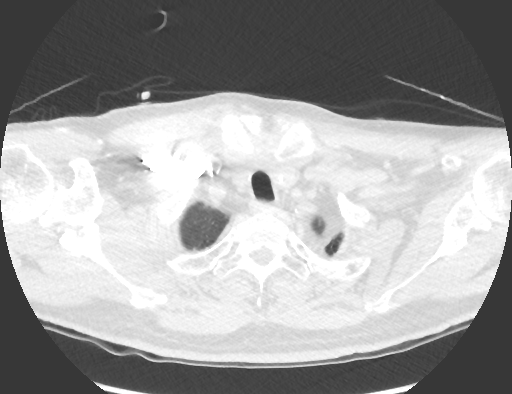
CT of the lungs, contrast-enhanced, axial slice, lung window settings.
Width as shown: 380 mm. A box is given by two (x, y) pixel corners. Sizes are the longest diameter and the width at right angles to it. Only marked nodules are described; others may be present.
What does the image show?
This slice shows a solid mass of about 16 by 16 mm in the left apical zone. It is larger on the slices below.
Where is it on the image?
Its bounding box is (322, 218)-(341, 238).